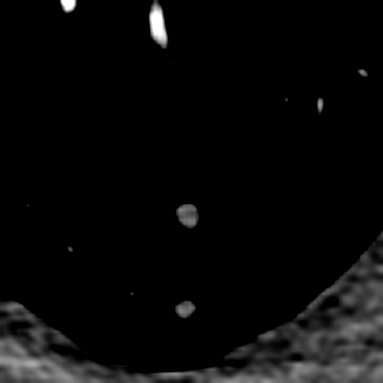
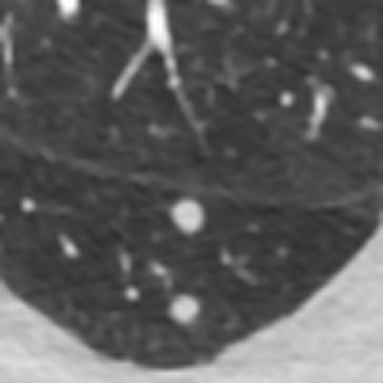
CT of the chest, several views of one lung nodule.
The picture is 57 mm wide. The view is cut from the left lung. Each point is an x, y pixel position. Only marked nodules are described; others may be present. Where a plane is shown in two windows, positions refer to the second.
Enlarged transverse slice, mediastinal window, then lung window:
There is a lung nodule in the left lung, surrounded by aerated lung, measuring about 5 mm. It lies at (188, 216).
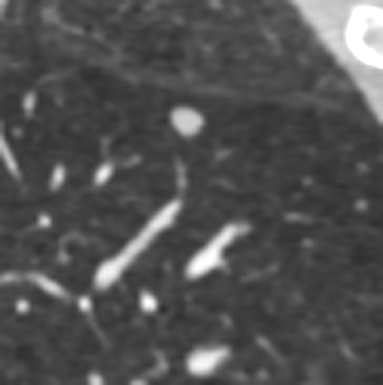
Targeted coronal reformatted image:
About 5 mm here. It lies at (189, 121).
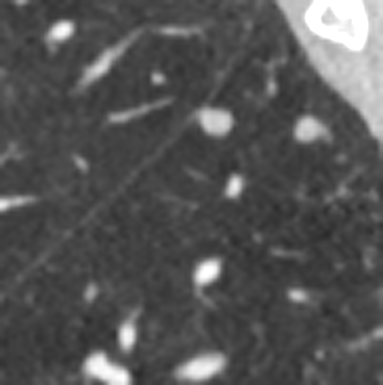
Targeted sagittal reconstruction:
The lung nodule measures about 5 mm here. Position: (218, 122).
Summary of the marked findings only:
Lung nodule in the left lung. It is 5 mm at its widest and spans 4 mm craniocaudally.